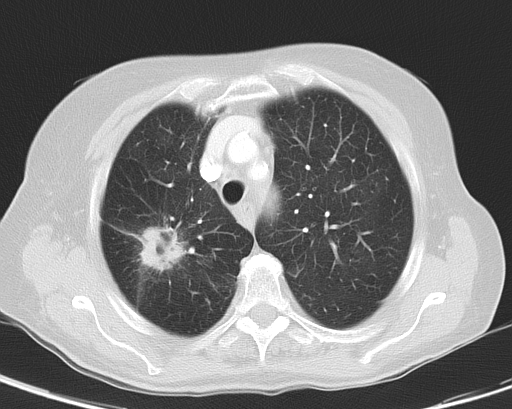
CT of the lungs with intravenous contrast, axial slice, lung window (level -500, width 1500 HU).
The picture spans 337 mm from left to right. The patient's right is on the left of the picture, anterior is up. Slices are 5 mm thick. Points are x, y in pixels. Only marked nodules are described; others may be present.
Findings: Solid mass in the right upper lobe, away from the chest wall, about 31 by 29 mm. It lies at (160, 251).